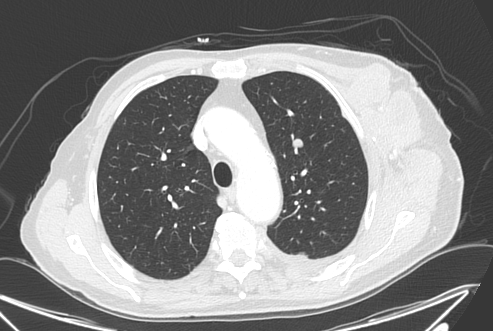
CT of the chest, contrast-enhanced, axial slice at the level of the upper lung zones, lung window (level -600, width 1500 HU).
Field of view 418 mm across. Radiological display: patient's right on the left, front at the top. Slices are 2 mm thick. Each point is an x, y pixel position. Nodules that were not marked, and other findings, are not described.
Findings: There is a rounded solid nodule in the upper zone of the left lung, surrounded by aerated lung, measuring about 8 mm. It lies at (298, 143).
Conclusion: Solid nodule in the left upper zone, mean diameter 8 mm.